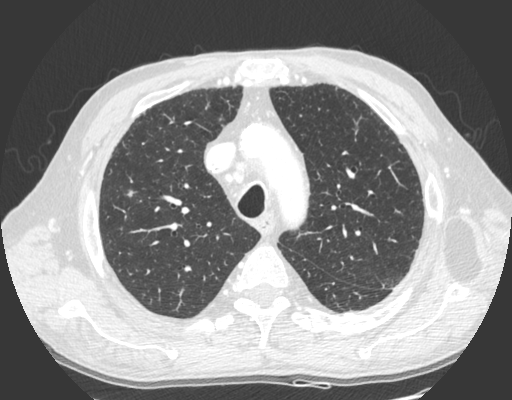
Chest CT with intravenous contrast, an overview slice, then enlarged views.
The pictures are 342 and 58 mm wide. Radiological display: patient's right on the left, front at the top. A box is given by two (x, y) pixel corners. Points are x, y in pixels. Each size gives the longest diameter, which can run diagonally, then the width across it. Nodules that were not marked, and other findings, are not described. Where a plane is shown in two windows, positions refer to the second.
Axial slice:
This slice shows a lung nodule of about 0.6 x 0.4 cm in the right upper zone, away from the chest wall. It lies at (131, 195).
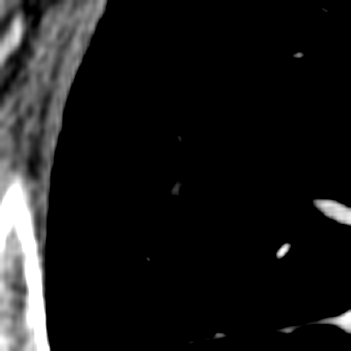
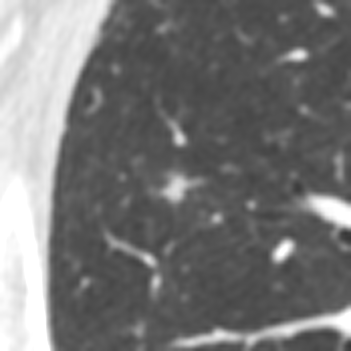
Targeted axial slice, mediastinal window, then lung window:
There is a lung nodule in the right upper lung, surrounded by aerated lung, measuring about 0.6 x 0.4 cm. Location on the image: (169, 170)-(189, 209).
Summary: Lung nodule in the right upper lung, up to 0.6 cm on these images.